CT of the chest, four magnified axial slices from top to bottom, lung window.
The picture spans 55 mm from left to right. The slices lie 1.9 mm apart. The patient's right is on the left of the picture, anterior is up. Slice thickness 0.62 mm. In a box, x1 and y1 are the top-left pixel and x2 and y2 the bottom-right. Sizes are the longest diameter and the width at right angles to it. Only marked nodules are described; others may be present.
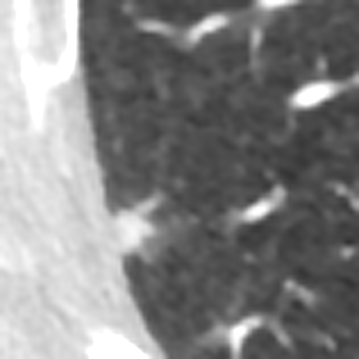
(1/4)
There is a solid nodule in the lung, measuring about 7 mm. Its bounding box is x1=114 y1=214 x2=152 y2=253.
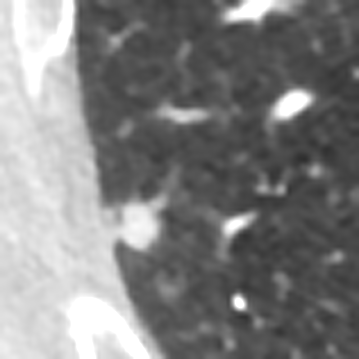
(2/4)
At this level it is about 8 x 6 mm. It is dense throughout, with no ground-glass part. Its bounding box is x1=123 y1=204 x2=158 y2=249.
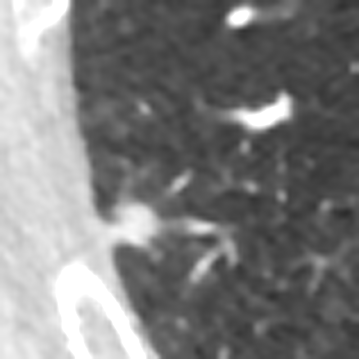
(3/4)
At this level it is about 7 mm. It lies within x1=118 y1=204 x2=158 y2=244.
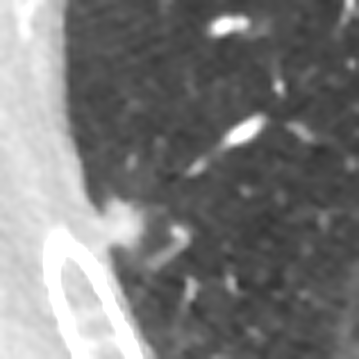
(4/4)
It measures about 7 x 5 mm on this slice. Location on the image: x1=109 y1=204 x2=140 y2=249.
Impression: Solid nodule in the lung. It measures 8 x 6 mm on its widest slice and 9 mm from top to bottom, volume about 270 mm³.